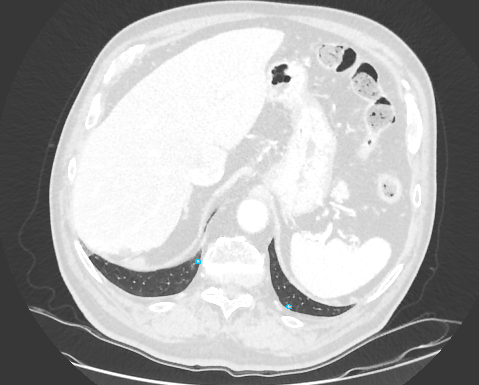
Thoracic CT, contrast-enhanced, axial slice, lung window (level -600, width 1500 HU).
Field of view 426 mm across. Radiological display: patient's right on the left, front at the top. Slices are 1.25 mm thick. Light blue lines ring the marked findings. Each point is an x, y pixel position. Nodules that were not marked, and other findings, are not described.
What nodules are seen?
Two nodules are seen on this slice. (1) 0.3 x 0.3 cm nodule in the right lower lung, at (198, 261). (2) 0.3 x 0.2 cm nodule in the lower zone of the left lung, posteriorly, at (288, 306).